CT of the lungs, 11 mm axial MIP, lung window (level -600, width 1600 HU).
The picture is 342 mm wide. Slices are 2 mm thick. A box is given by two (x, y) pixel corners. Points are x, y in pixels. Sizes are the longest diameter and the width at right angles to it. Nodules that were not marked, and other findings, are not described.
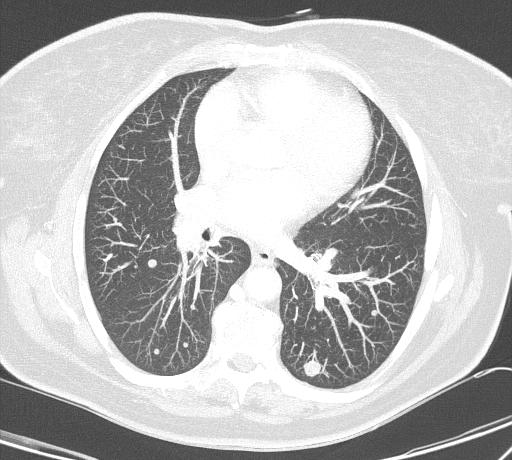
- Findings: Seven nodules are seen on this projection. (1) Pulmonary nodule, 0.4 x 0.4 cm, in the mid zone of the right lung, at (115, 219). (2) 0.8 x 0.7 cm pulmonary nodule in the mid zone of the right lung, within (148, 258)-(157, 270). (3) Pulmonary nodule, 0.6 x 0.5 cm, in the mid zone of the right lung, posteriorly, within (153, 348)-(160, 356). (4) 0.4 x 0.4 cm pulmonary nodule in the right mid lung, posteriorly, at (185, 345). (5) Pulmonary nodule, 0.5 x 0.4 cm, in the mid zone of the right lung, posteriorly, within (190, 304)-(196, 310). (6) 1.8 x 1.2 cm solid pulmonary nodule in the left lung, posteriorly, within (303, 359)-(328, 377). (7) Pulmonary nodule, 0.6 x 0.5 cm, in the left lung, posterior, within (370, 310)-(378, 316).
- Impression: Multiple pulmonary nodules in both lungs, up to 1.8 cm here.